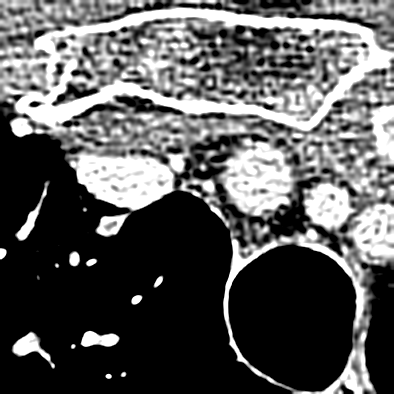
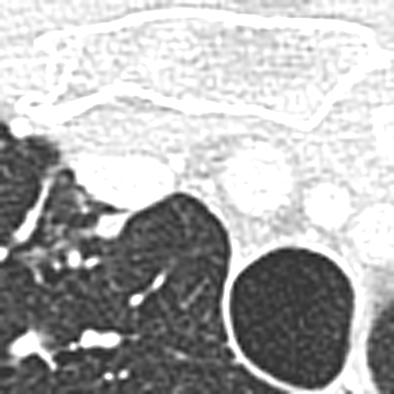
CT of the lungs, magnified axial slice, mediastinal window, then lung window.
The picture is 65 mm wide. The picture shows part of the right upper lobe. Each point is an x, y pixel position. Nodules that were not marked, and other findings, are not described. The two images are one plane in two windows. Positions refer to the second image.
Description: This slice shows a lesion of about 6 by 4 mm in the right upper lobe, against the mediastinum or hilum. It lies at (113, 225).
Summary: 6 mm lesion in the right upper lobe.